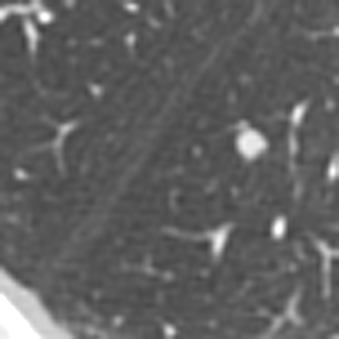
Chest CT, enlarged axial image, lung window (level -600, width 1600 HU).
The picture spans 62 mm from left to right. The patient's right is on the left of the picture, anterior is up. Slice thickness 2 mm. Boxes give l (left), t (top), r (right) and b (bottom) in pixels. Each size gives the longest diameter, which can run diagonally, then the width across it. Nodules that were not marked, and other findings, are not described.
On this image: There is a nodule in the lung, measuring about 4 mm. It lies within l=241, t=138, r=262, b=155.